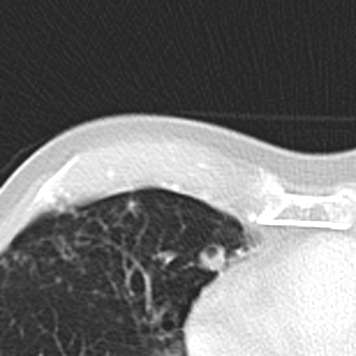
Chest CT, magnified transverse slice, lung window settings.
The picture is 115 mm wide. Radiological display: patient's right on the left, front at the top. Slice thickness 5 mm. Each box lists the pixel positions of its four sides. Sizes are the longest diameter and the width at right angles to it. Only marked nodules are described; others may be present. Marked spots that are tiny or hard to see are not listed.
At least five nodules are seen on this slice. (1) 6 x 3 mm nodule, within left=12, top=252, right=29, bottom=260. (2) 9 x 4 mm nodule, abutting the pleura, within left=53, top=206, right=79, bottom=218. (3) 5 mm nodule, within left=127, top=201, right=139, bottom=215. (4) Lesion, 7 x 5 mm, within left=155, top=250, right=175, bottom=265. (5) Cluster of touching nodules or irregular nodule, 15 x 8 mm, within left=201, top=247, right=244, bottom=272.